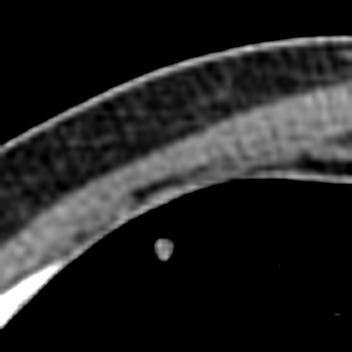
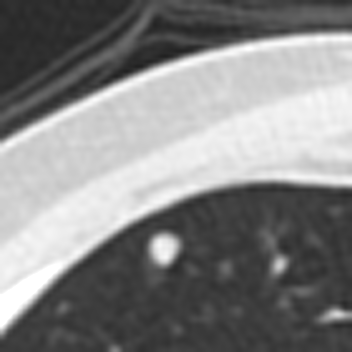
CT of the chest, one nodule in several planes.
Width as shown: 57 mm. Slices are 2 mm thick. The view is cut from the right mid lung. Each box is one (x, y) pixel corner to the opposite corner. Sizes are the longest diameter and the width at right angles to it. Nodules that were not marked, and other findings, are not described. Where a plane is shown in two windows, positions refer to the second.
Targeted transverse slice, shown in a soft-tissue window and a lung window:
This slice shows a nodule of about 7 mm in the right mid lung, peripheral. Location on the image: (146, 231) to (185, 266).
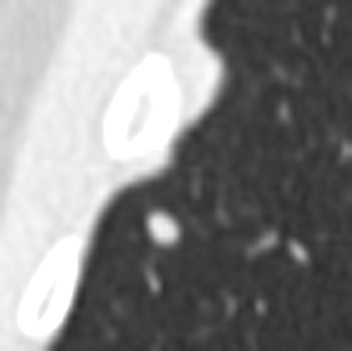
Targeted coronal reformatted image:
A nodule is seen in the mid zone of the right lung; it measures about 7 mm on this plane. It lies within (146, 209) to (184, 245).
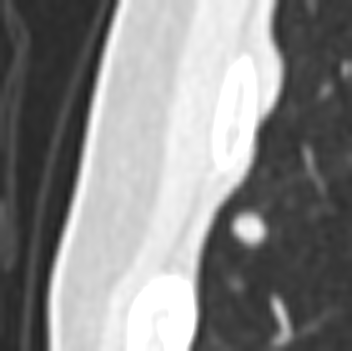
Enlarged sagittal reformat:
This plane shows a nodule of about 6 mm in the mid zone of the right lung. Position: (232, 209) to (265, 245).
Impression: Nodule in the right mid lung. It has a volume of about 140 mm³ and a craniocaudal extent of 6 mm.